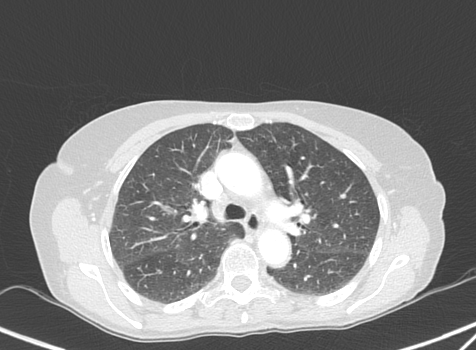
CT of the lungs, contrast-enhanced, whole-chest slice followed by magnified views.
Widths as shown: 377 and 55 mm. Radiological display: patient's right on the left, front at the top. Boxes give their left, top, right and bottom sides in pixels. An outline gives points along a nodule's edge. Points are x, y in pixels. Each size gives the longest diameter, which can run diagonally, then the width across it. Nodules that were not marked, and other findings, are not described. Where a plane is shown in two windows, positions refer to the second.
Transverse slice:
A nodule is seen in the left lung, away from the chest wall; it measures about 0.5 x 0.5 cm on this slice. Location on the image: left=340, top=194, right=346, bottom=199.
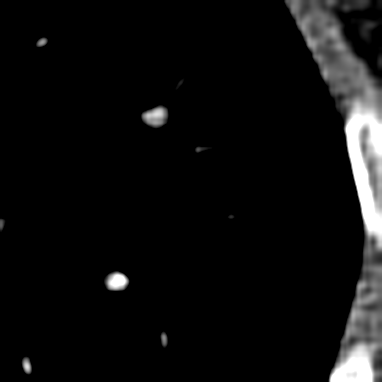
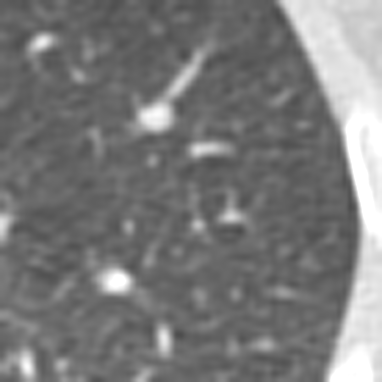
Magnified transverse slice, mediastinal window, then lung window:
A nodule is seen in the lung, surrounded by aerated lung; it measures about 0.5 x 0.5 cm on this slice. Outline: (174, 106) (154, 105) (141, 116) (149, 135) (175, 130).
Summary: Nodule in the left lung, up to 0.5 cm on these images.